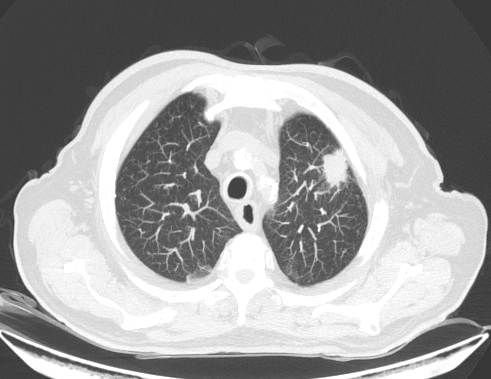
CT of the chest, non-contrast, axial maximum intensity projection, 10 mm slab, lung window settings.
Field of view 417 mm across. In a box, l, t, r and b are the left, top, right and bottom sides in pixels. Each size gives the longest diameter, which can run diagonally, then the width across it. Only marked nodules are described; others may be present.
Findings: A solid mass is seen in the upper zone of the left lung; it measures about 39 by 26 mm on this projection. Its bounding box is l=322, t=145, r=350, b=190.
Summary: Solid mass in the left upper zone, 39 mm.